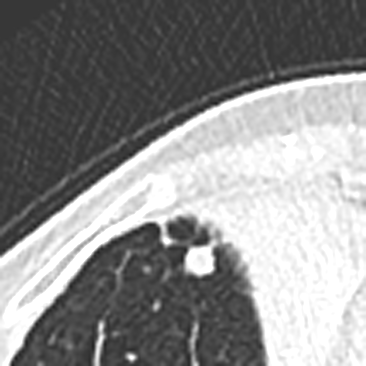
Thoracic CT, enlarged transverse slice, lung window (level -600, width 1500 HU).
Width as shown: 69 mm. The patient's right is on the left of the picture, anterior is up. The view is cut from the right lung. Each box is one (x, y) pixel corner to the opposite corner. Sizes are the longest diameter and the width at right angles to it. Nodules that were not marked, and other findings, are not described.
On this image: Solid pulmonary nodule in the right lung, peripheral, about 0.7 x 0.6 cm. Its bounding box is (185, 250) to (214, 279).
Conclusion: Right lung: solid pulmonary nodule, 0.6 cm in average diameter.